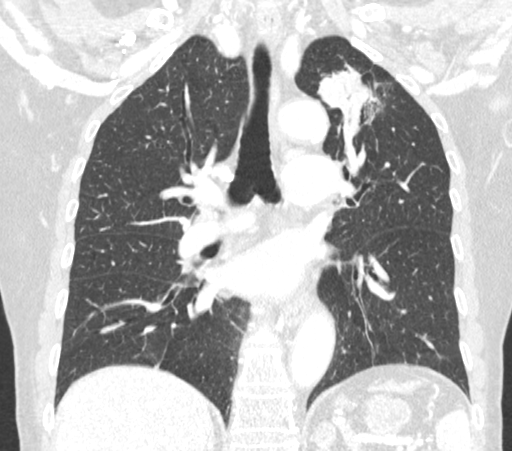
Chest CT, contrast-enhanced, coronal reformat, lung window settings.
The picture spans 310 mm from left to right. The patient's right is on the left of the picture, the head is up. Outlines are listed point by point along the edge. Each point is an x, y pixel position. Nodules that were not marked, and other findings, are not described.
FINDINGS: A solid lung mass is seen in the left upper lobe; it measures about 3.5 x 2.9 cm on this plane. It is dense throughout, with no ground-glass part. Outline: (323, 79) (319, 93) (329, 105) (338, 106) (343, 113) (359, 113) (364, 101) (375, 99) (370, 91) (360, 85) (359, 75) (349, 66) (348, 71) (333, 73) (330, 78).
Impression: Solid lung mass in the left upper lobe, 3.5 cm. A lung mass over 3 cm is treated as cancer until proven otherwise and usually needs PET/CT and tissue sampling.